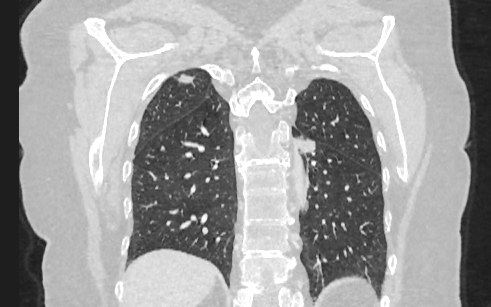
Chest CT, coronal reformat, lung window.
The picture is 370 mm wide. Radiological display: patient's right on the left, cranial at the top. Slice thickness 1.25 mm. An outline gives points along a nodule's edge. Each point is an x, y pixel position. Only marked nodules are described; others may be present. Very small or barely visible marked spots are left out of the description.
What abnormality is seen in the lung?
There is a solid nodule in the left mid zone, measuring about 17 by 11 mm.
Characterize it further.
It is dense throughout, with no ground-glass part.
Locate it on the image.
Outline: (297, 138) (298, 144) (301, 150) (315, 150) (316, 147) (314, 141) (304, 141) (303, 138).